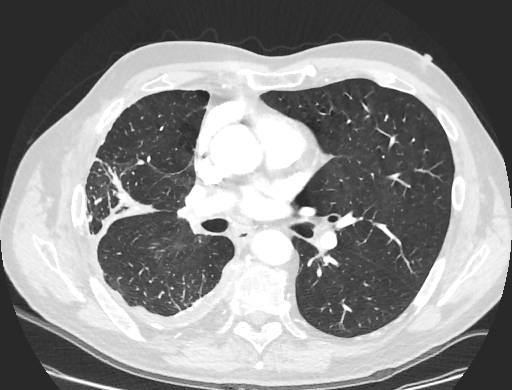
CT of the lungs, six axial slices from top to bottom, lung window (level -550, width 1400 HU).
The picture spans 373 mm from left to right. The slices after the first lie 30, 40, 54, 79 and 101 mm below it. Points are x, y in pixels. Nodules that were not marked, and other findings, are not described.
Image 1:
No nodule is recorded at this level.
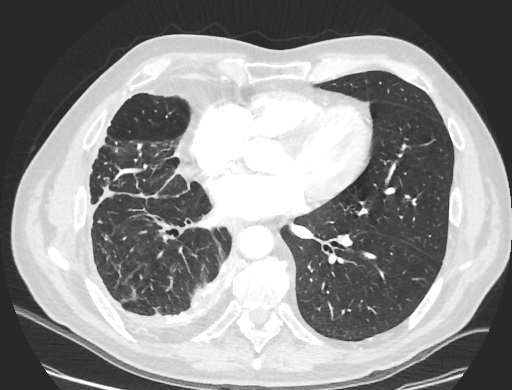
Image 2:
This slice shows a nodule of about 4 mm in the right lung, close to the pleura. It lies about 4 mm from the chest wall pleura. Location on the image: (99, 221).
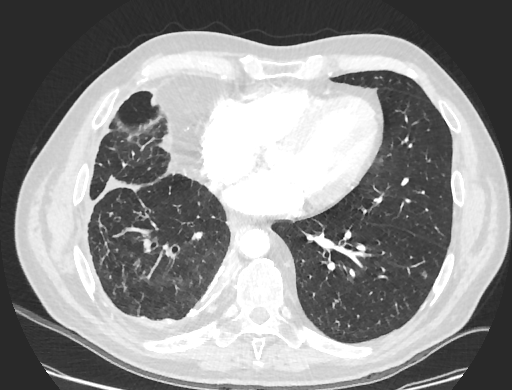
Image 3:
A nodule is seen in the left lung, posterior, peripheral; it measures about 5 mm on this slice. Distance to the pleura is about 6 mm. It lies at (424, 274).
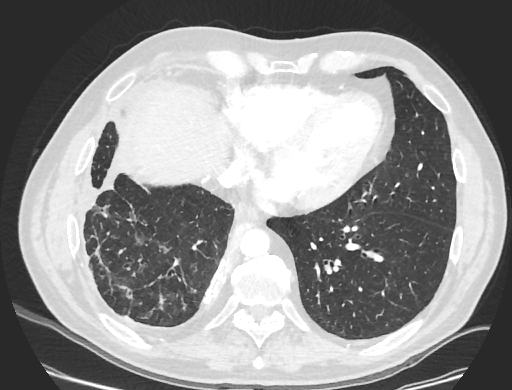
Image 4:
No nodule is marked on this slice.
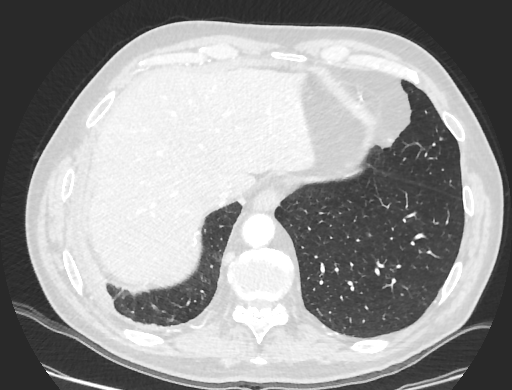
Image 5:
There is a nodule in the left lower lung, anteriorly, measuring about 3 mm. It is larger on the slices below. It lies at (441, 139).
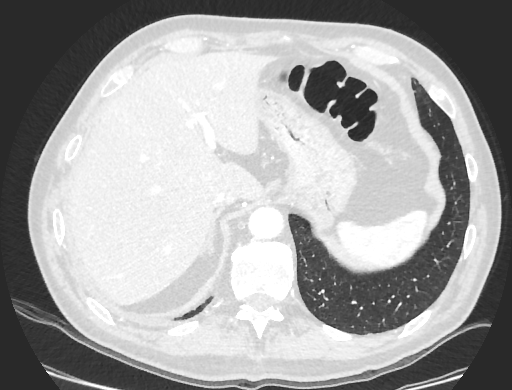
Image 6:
No nodule is marked on this slice.
IMPRESSION: Three nodules are seen on these slices in both lungs.